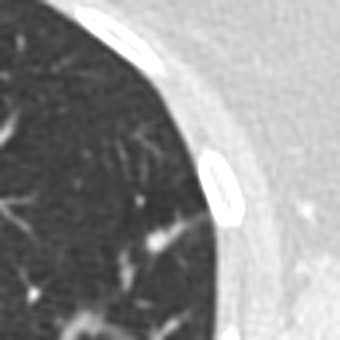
CT of the chest, transverse slice, magnified, lung window (level -550, width 1400 HU).
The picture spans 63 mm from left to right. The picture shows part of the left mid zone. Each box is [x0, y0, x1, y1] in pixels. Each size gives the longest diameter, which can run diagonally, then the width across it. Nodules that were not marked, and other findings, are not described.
{"findings": "Nodule in the left mid zone, close to the pleura, about 5 mm.", "position": "It lies within [148, 232, 171, 255].", "impression": "Nodule in the left mid lung, 5 mm."}